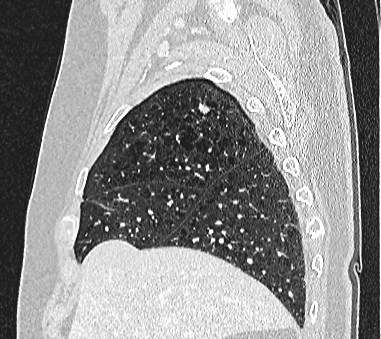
CT of the chest, contrast-enhanced, sagittal reconstruction, lung window (level -450, width 1500 HU).
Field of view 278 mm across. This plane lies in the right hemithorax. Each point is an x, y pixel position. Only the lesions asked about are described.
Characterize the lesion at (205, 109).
Solid nodule in the right upper lobe, about 0.6 x 0.6 cm.